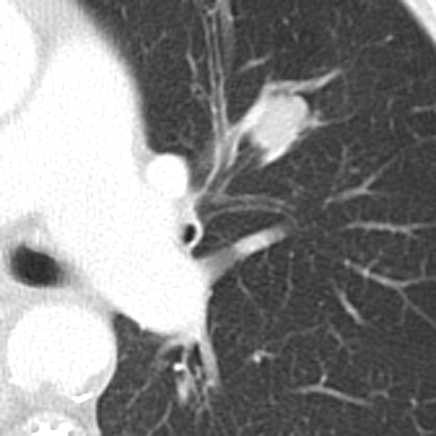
Thoracic CT, transverse slice, magnified, lung window.
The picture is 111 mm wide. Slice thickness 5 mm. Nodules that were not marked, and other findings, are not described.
FINDINGS: Solid nodule in the lung, away from the chest wall, about 17 x 13 mm. It is dense throughout, with no ground-glass part.